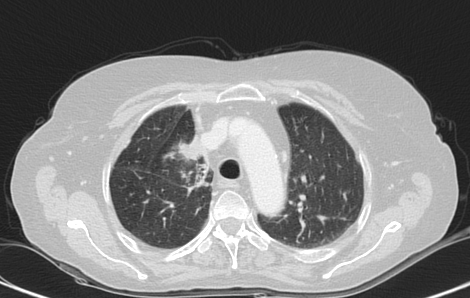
Thoracic CT, contrast-enhanced, axial slice, lung window.
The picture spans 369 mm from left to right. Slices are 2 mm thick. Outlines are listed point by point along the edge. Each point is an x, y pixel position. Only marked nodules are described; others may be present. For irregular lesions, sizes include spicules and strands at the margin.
Description: This slice shows a solid mass of about 2.2 x 1.9 cm in the right lung. Its outline runs through 196,134 194,140 190,144 183,143 179,144 179,153 186,159 188,159 190,157 196,159 201,153 202,146.